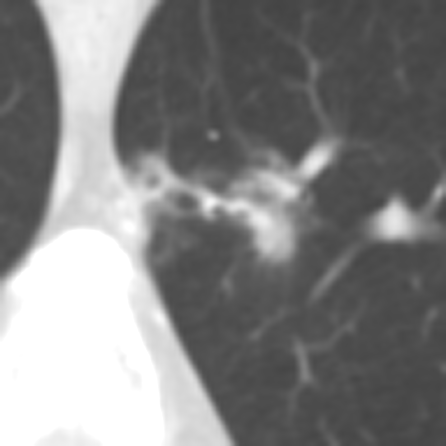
Thoracic CT, axial slice, magnified, lung window (level -600, width 1500 HU).
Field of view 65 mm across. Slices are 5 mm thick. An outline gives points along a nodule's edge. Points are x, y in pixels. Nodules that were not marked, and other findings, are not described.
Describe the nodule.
There is a solid nodule in the lung, measuring about 0.9 x 0.8 cm.
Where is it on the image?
Outline: (257, 210) (256, 253) (268, 264) (296, 258) (300, 215).